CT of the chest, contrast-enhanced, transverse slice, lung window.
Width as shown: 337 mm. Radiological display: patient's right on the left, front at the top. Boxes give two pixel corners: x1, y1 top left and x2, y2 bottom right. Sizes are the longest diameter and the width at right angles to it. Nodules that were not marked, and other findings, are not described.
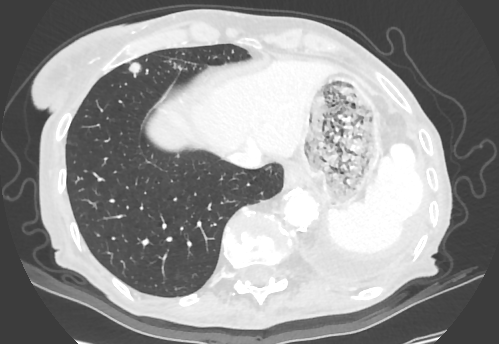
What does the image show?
A solid nodule is seen in the right lung, anteriorly; it measures about 9 mm on this slice.
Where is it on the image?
Position: x1=129 y1=62 x2=141 y2=73.